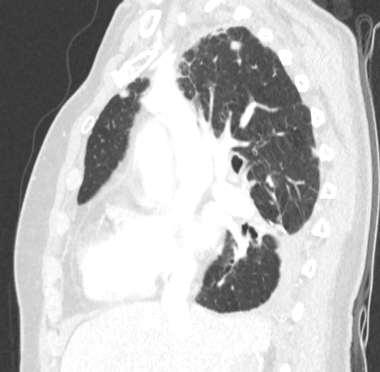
Chest CT, sagittal reformatted image, lung window.
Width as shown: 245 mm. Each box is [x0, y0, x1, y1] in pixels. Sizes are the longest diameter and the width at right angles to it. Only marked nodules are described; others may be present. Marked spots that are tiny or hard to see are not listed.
On this image: This plane shows at least two nodules. (1) 8 by 6 mm solid nodule in the upper lobe, within [230, 42, 242, 49]. (2) 8 by 5 mm nodule, posteriorly, within [311, 147, 318, 157].
Impression: Multiple pulmonary nodules, up to 8 mm here.